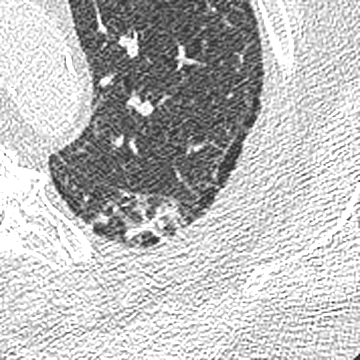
CT of the chest, series of six magnified axial images, cranial to caudal, lung window.
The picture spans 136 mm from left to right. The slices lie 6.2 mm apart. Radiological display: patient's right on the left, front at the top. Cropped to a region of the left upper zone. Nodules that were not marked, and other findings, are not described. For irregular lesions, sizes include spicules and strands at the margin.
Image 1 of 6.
Solid mass in the upper zone of the left lung, about 2.4 x 1.8 cm. It is larger on the slices below.
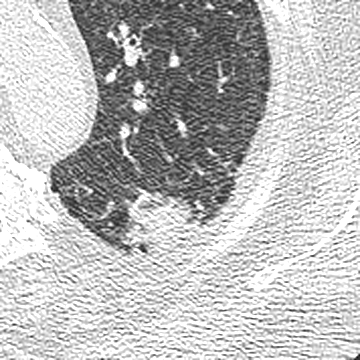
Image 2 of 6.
Solid mass in the upper zone of the left lung, about 3.0 x 2.2 cm.
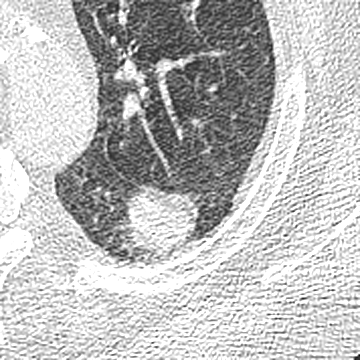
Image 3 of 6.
Solid mass in the upper zone of the left lung, about 2.9 x 2.8 cm. It is of uniform soft-tissue density and hides the vessels within it.
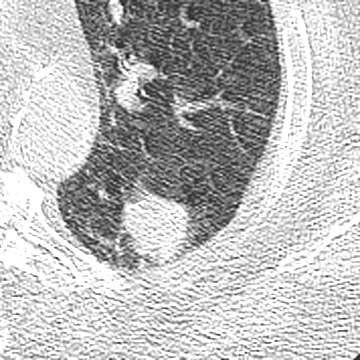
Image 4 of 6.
This slice shows a solid mass of about 3.2 x 2.6 cm in the left upper lung.
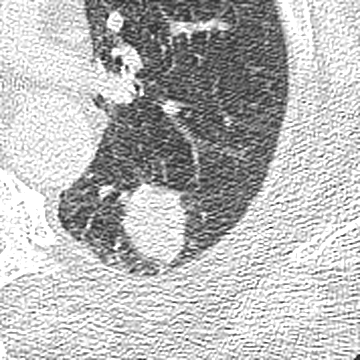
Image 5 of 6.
There is a solid mass in the left upper zone, measuring about 3.3 x 2.6 cm.
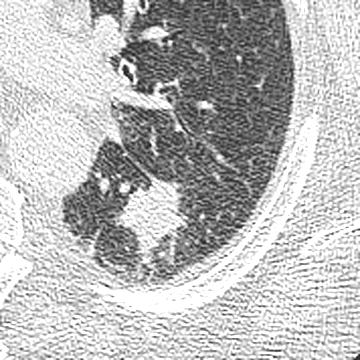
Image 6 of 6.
Solid mass in the left upper lung, about 3.5 x 2.8 cm.
Summary: Solid mass in the upper zone of the left lung, up to 3.5 cm on these images.